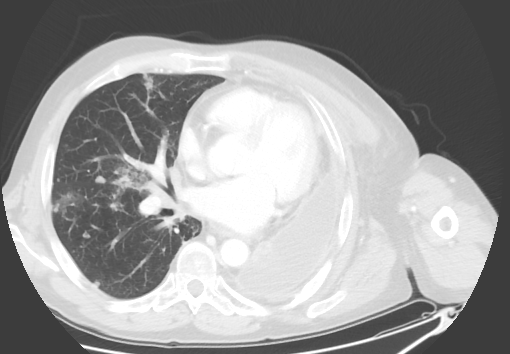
CT of the lungs, contrast-enhanced, axial image, lung window settings.
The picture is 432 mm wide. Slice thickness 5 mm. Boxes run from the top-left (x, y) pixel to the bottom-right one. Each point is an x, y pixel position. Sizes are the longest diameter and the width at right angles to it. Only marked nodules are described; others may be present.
This slice shows five pulmonary nodules. (1) 0.4 x 0.4 cm nodule in the right lung, abutting the pleura, at (56, 209). (2) Nodule, 0.4 x 0.3 cm, in the right lung, peripheral, at (59, 181). (3) 0.5 x 0.4 cm nodule in the right lung, posteriorly, at (97, 284). (4) Nodule, 1.1 x 0.6 cm, in the right lung, surrounded by aerated lung, within (95, 177) to (106, 183). (5) Nodule, 1.4 x 1.0 cm, anteriorly, against the costal pleura, within (144, 75) to (153, 89).